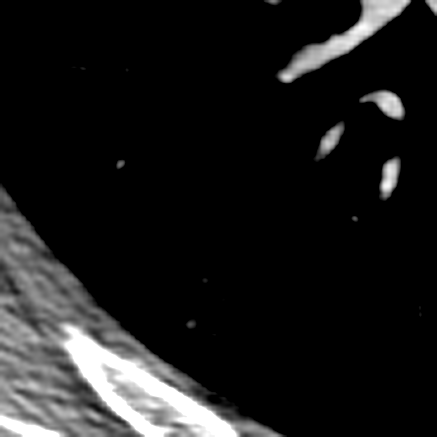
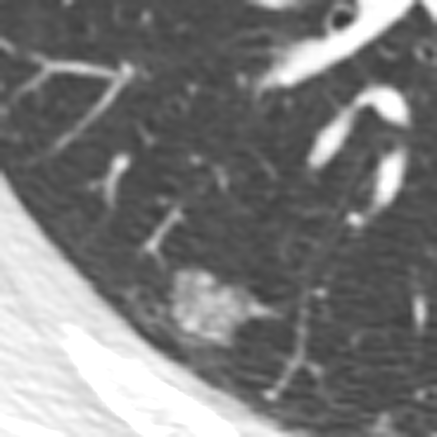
Thoracic CT, enlarged axial slice, mediastinal window, then lung window.
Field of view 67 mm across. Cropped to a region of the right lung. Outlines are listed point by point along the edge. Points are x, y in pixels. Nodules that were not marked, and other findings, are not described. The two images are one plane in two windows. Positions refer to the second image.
Description: This slice shows a subsolid nodule of about 13 by 10 mm in the right lung, subpleural. It lies about 4 mm from the chest wall pleura. Its edge follows 178,276 176,320 192,336 228,346 235,332 249,327 250,310 215,276 201,271.
Conclusion: 13 mm subsolid nodule in the right lung.